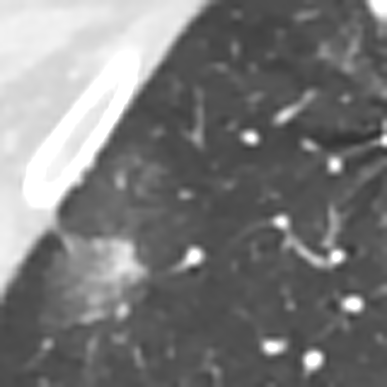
CT of the lungs, targeted axial slice, lung window.
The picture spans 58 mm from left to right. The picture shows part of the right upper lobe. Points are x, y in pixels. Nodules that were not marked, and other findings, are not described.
FINDINGS: Pulmonary nodule in the right upper lobe, about 5 mm. Position: (126, 260).